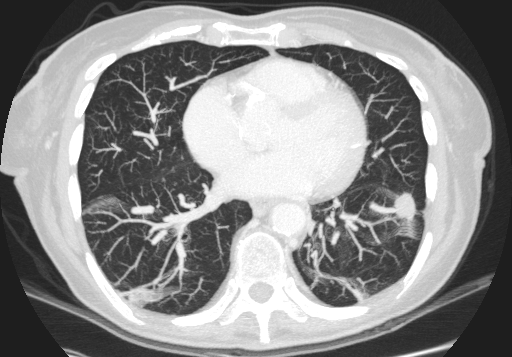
CT of the chest, contrast-enhanced, axial MIP over 10 mm, lung window.
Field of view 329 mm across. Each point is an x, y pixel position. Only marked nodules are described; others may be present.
Description: Solid pulmonary nodule in the lower zone of the left lung, about 17 by 13 mm. It lies at (405, 207).
Impression: 17 mm solid pulmonary nodule in the left lower lung.